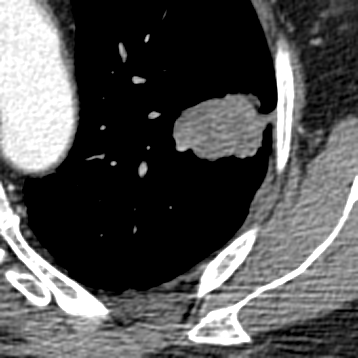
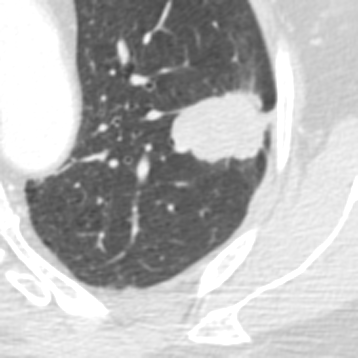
Thoracic CT, multiplanar views of a lung mass.
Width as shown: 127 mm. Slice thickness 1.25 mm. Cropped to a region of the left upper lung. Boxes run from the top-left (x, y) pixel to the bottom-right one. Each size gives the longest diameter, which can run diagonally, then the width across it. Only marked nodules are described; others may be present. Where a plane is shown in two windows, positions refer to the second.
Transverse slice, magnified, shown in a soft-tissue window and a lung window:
A solid lung mass is seen in the left upper lung; it measures about 37 x 24 mm on this slice. On the soft-tissue window it remains visible, about 40 HU. Location on the image: (173, 94) to (273, 159).
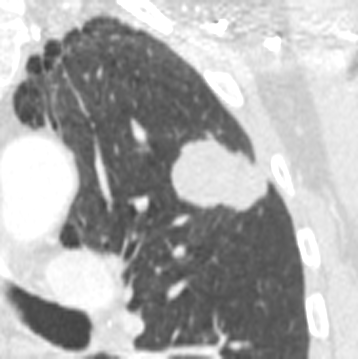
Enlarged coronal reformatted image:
Solid lung mass in the upper zone of the left lung, about 35 x 25 mm. It lies within (173, 141) to (270, 210).
Summary: Solid lung mass in the left upper zone. It is 37 x 24 mm at its widest and spans 25 mm craniocaudally.